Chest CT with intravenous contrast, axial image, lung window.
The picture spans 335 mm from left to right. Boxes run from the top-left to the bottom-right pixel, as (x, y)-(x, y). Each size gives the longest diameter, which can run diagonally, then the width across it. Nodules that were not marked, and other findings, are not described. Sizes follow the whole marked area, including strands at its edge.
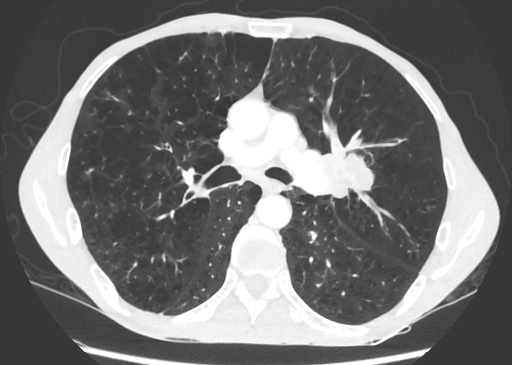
Lobulated or irregular solid mass in the mid zone of the left lung, about 44 x 40 mm. It is of uniform soft-tissue density and hides the vessels within it. Its bounding box is (317, 138)-(373, 198).